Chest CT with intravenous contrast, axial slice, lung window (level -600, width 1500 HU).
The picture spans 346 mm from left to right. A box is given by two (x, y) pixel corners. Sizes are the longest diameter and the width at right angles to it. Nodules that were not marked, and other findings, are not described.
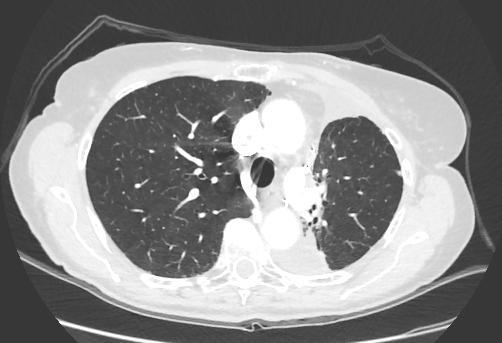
Description: Nodule in the left upper zone, abutting the pleura, about 0.6 x 0.4 cm. Location on the image: (396, 171)-(402, 177).